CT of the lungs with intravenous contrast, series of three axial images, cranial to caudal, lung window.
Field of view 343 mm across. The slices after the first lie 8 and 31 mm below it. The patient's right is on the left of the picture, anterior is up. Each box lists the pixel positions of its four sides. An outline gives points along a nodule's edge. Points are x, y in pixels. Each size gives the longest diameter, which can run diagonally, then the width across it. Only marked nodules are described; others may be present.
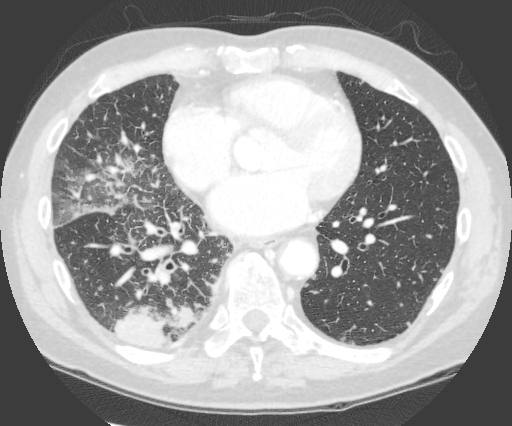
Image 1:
Solid nodule in the lower zone of the right lung, posterior, about 1.4 x 1.1 cm. It is dense throughout, with no ground-glass part. Outline: (190, 308) (182, 307) (182, 310) (179, 313) (181, 316) (180, 323) (178, 325) (179, 326) (185, 326) (190, 321) (192, 321) (193, 313).
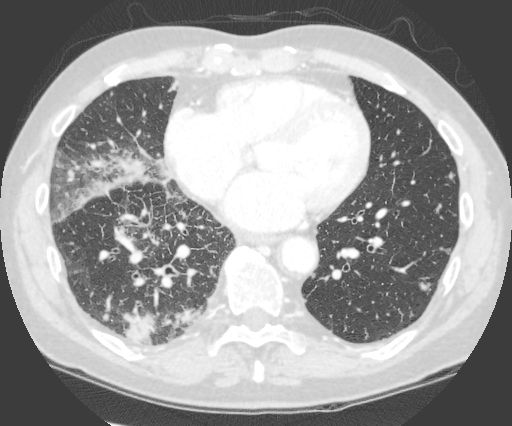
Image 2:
It measures about 1.0 x 0.6 cm on this slice. Position: left=182, top=311, right=191, bottom=324.
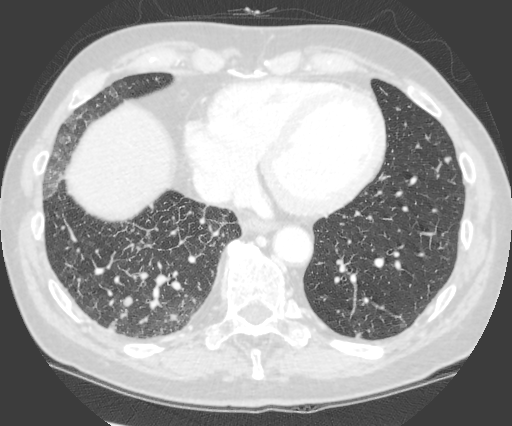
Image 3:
No marked nodule on this slice.
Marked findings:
Solid nodule in the right lower zone, up to 1.4 cm on these images.